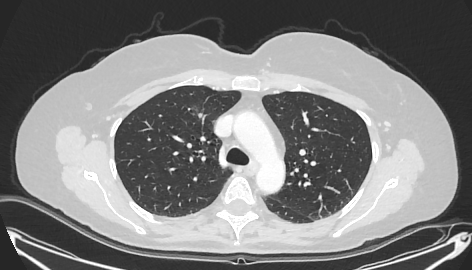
Thoracic CT with intravenous contrast, five axial slices from top to bottom, lung window (level -500, width 1500 HU).
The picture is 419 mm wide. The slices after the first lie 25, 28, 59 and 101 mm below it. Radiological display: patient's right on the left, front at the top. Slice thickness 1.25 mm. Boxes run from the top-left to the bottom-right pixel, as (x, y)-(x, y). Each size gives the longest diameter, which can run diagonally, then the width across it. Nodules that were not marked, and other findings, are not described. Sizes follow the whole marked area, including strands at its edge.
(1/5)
No nodule is recorded at this level.
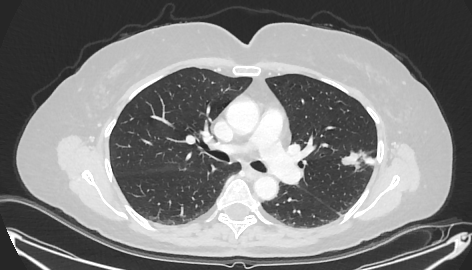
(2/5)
Solid mass in the left mid zone, about 28 by 13 mm. It lies within (342, 154)-(373, 169).
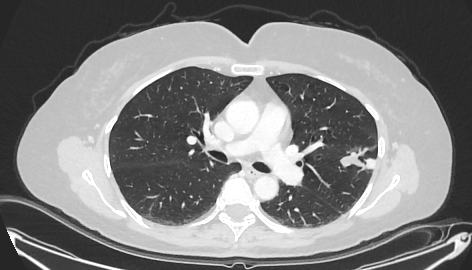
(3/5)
This slice shows a solid mass of about 32 by 20 mm in the left mid zone, abutting the pleura. Location on the image: (340, 149)-(375, 169).
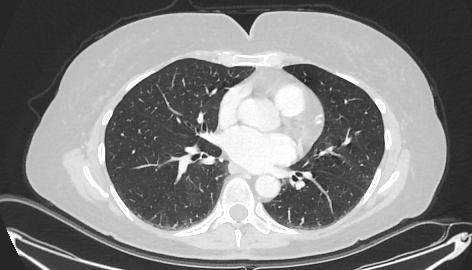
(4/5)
No marked nodule on this slice.
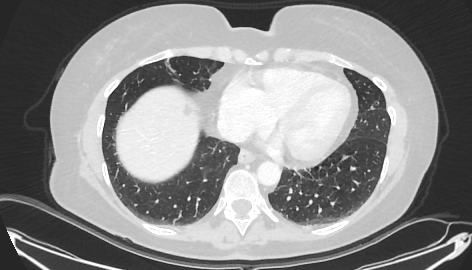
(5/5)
No nodule is marked on this slice.
IMPRESSION: Solid mass in the left mid lung, up to 32 mm on these images.